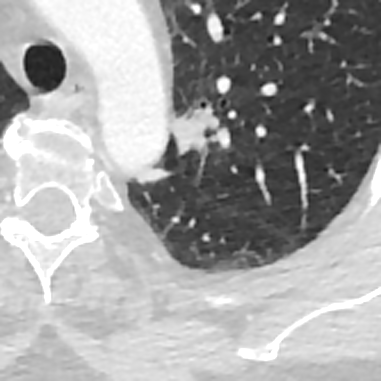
Chest CT, targeted axial image, lung window (level -450, width 1500 HU).
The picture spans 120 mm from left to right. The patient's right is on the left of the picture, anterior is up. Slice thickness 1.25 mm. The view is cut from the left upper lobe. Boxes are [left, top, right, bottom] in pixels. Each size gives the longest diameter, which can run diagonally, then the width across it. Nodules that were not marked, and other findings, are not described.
Description: Solid nodule in the left upper lobe, about 16 x 12 mm. It is dense throughout, with no ground-glass part. Location on the image: [173, 110, 211, 154].